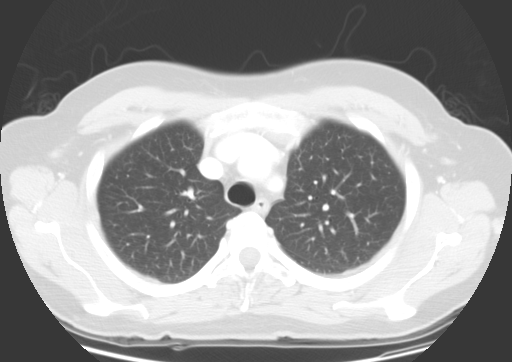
Thoracic CT, six axial slices from top to bottom, lung window.
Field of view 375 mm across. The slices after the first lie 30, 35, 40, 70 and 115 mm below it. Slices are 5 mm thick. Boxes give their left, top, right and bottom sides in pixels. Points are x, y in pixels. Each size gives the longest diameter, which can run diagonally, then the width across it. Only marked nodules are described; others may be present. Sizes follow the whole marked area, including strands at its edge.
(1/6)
No nodule is marked on this slice.
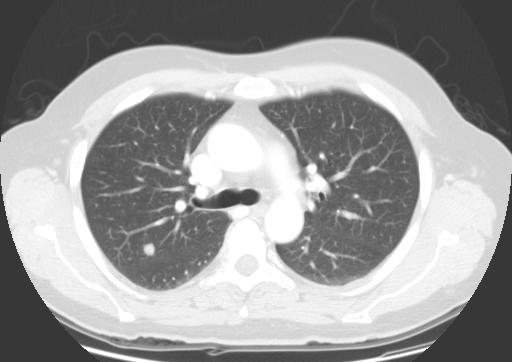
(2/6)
A rounded solid nodule is seen in the right lung, posteriorly, away from the chest wall; it measures about 10 by 10 mm on this slice. Location on the image: left=143, top=243, right=154, bottom=256.
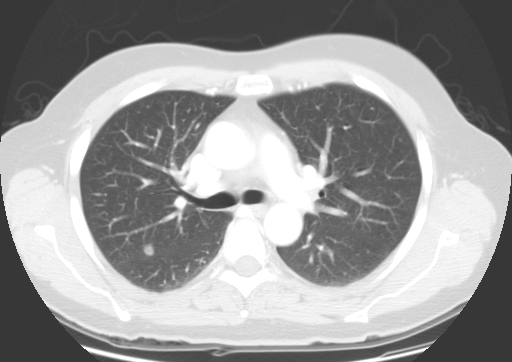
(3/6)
A solid nodule is seen in the right lung, posteriorly, away from the chest wall; it measures about 9 mm on this slice. Location on the image: left=144, top=245, right=154, bottom=255.
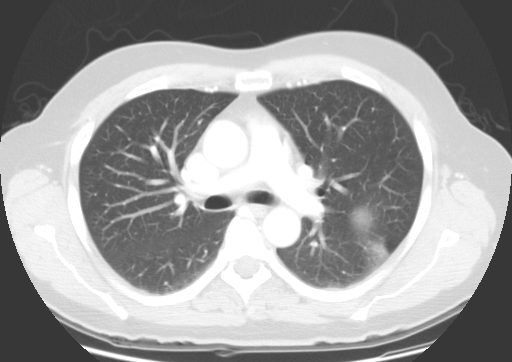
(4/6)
Solid mass in the mid zone of the left lung, about 46 by 18 mm. It lies within left=350, top=207, right=387, bottom=265.
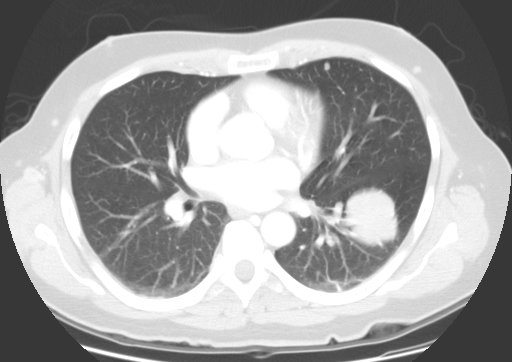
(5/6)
This slice shows two pulmonary lesions. (1) Nodule, 7 by 5 mm, in the left lung, anterior, close to the pleura, at (328, 65). (2) Solid mass, 48 by 42 mm, in the left mid zone, within left=343, top=187, right=399, bottom=246.
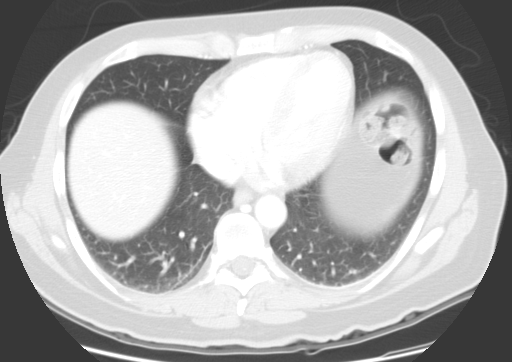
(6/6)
No nodule is marked on this slice.
Impression: Three lesions are seen on these slices in both lungs.